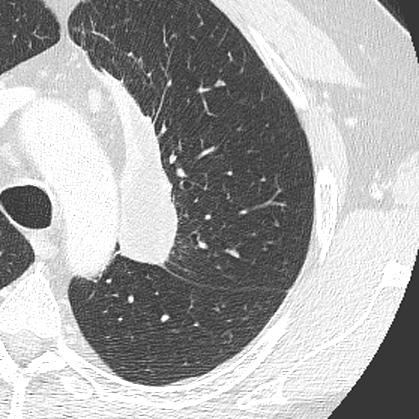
CT of the lungs, targeted axial image, lung window (level -600, width 1500 HU).
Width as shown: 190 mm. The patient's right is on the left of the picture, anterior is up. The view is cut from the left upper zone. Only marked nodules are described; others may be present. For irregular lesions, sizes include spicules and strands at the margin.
- Findings: Elongated, band-like lesion in the left upper lung, abutting the mediastinal or hilar structures, about 92 x 30 mm.
- Appearance: It is of uniform soft-tissue density and hides the vessels within it.